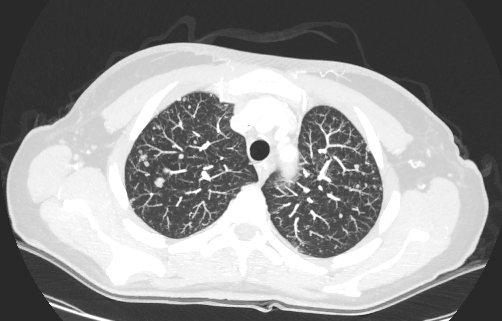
CT of the lungs, axial MIP over 10 mm, lung window (level -550, width 1400 HU).
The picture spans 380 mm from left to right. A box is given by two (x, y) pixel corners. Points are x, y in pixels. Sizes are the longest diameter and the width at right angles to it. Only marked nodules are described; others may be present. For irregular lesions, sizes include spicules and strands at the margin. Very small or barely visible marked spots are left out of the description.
On this image: At least ten nodules are seen on this projection. (1) 4 mm lung nodule in the upper zone of the right lung, posteriorly, at (131, 202). (2) Lung nodule, 3 mm, in the right upper lung, posterior, at (134, 199). (3) Cluster of touching nodules or irregular nodule, 15 by 6 mm, in the right upper lung, within (139, 150)-(149, 168). (4) Lung nodule, 11 by 8 mm, in the right upper lobe, within (154, 177)-(166, 189). (5) Lung nodule, 6 mm, in the right upper lung, within (163, 168)-(171, 174). (6) 6 mm lung nodule in the upper zone of the right lung, at (181, 156). (7) 5 mm lung nodule in the left upper lung, posteriorly, at (341, 215). (8) Lung nodule, 5 mm, in the upper zone of the left lung, within (354, 164)-(360, 169). (9) Lung nodule, 3 mm, in the left upper zone, at (358, 186). (10) Lung nodule, 6 by 4 mm, in the left upper lung, anterior, at (368, 149).
Impression: Multiple pulmonary nodules in both lungs, up to 15 mm here.